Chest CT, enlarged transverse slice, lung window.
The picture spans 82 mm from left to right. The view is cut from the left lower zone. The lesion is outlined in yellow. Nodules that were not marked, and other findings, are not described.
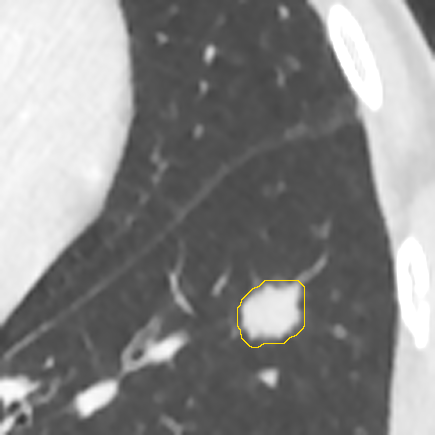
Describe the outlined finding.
This slice shows a solid lung nodule of about 15 x 12 mm in the left lower lung.